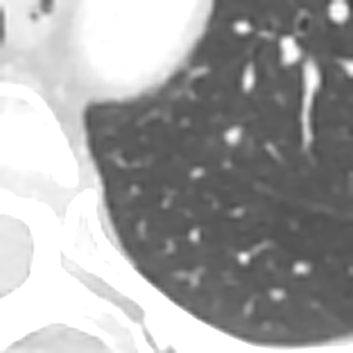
CT of the lungs, transverse slice, magnified, lung window (level -600, width 1600 HU).
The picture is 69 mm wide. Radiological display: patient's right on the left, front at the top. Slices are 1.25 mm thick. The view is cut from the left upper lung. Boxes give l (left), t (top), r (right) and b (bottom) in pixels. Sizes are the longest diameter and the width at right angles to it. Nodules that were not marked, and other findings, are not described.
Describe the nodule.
A lung nodule is seen in the left upper lung; it measures about 5 mm on this slice.
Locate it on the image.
Location on the image: l=226, t=127, r=246, b=148.